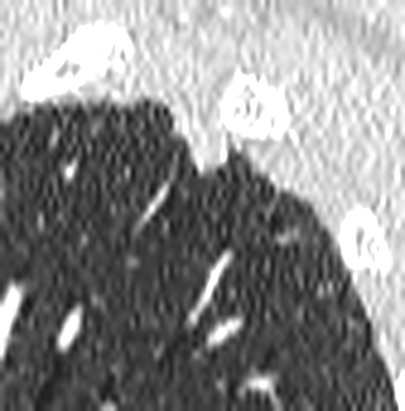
CT of the lungs, enlarged sagittal reformat, lung window (level -500, width 1500 HU).
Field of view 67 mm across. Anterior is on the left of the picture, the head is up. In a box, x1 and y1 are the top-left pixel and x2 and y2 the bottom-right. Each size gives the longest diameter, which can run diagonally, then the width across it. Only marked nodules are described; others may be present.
Solid lesion in the lung, about 0.8 x 0.7 cm. It is of uniform soft-tissue density and hides the vessels within it. Its bounding box is x1=188 y1=129 x2=228 y2=166.